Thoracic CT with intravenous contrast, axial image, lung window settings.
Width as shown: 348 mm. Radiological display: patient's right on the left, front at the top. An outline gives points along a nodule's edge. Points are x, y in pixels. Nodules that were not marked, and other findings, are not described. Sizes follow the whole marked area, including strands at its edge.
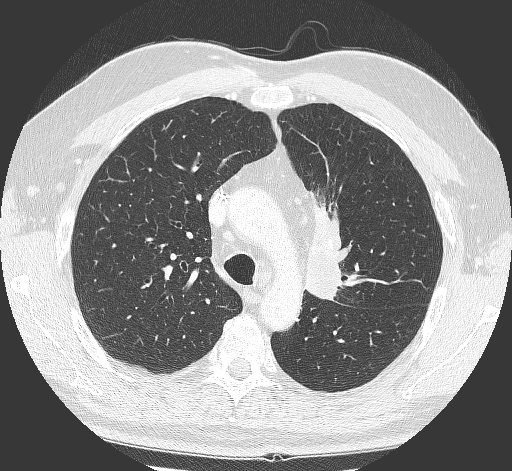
On this image: This slice shows a solid lung mass of about 74 x 32 mm in the left upper lobe. Outline: 311,192 317,221 305,271 305,290 331,298 340,281 334,260 337,212 335,208 328,216 328,197 321,197 317,204.